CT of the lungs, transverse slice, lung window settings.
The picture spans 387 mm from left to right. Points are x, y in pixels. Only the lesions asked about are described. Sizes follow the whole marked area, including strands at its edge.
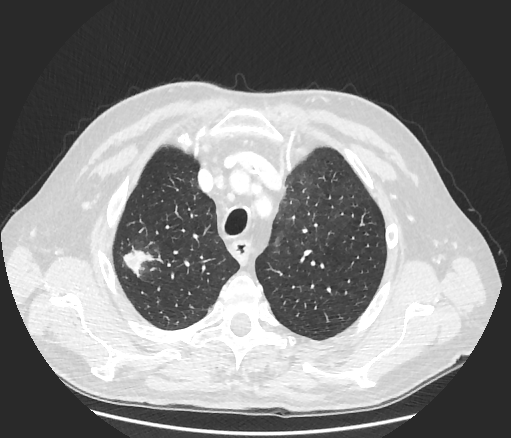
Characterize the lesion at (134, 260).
Lobulated or irregular solid nodule in the right upper lobe, about 24 by 23 mm. It is of uniform soft-tissue density and hides the vessels within it.